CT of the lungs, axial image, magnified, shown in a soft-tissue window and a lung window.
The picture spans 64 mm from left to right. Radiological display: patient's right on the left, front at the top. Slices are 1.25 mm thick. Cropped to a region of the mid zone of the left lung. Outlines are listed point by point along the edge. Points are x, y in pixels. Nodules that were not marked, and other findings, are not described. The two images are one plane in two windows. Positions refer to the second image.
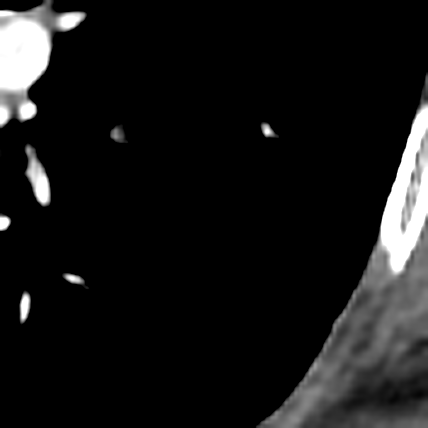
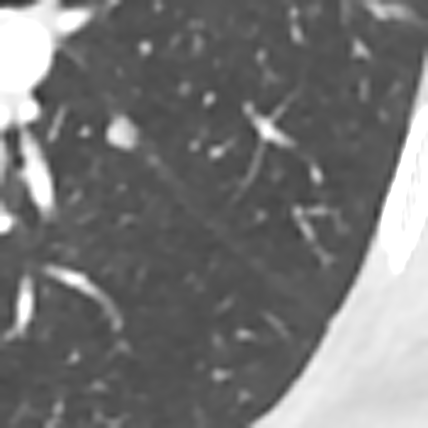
A nodule is seen in the left mid zone, away from the chest wall; it measures about 6 mm on this slice. Outline: (128, 117) (108, 123) (109, 154) (135, 147) (140, 134).